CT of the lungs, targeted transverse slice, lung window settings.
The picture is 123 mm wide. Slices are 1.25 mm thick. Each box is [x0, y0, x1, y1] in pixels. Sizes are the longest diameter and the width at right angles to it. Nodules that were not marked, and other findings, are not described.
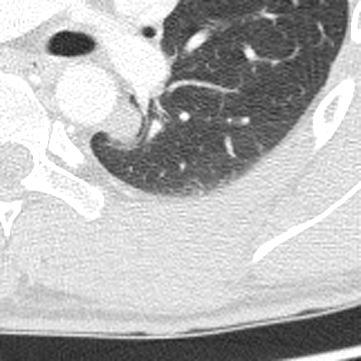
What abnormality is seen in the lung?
This slice shows a solid nodule of about 1.4 x 1.2 cm in the lung. It is larger on the slices above.
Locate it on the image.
Its bounding box is [102, 108, 140, 145].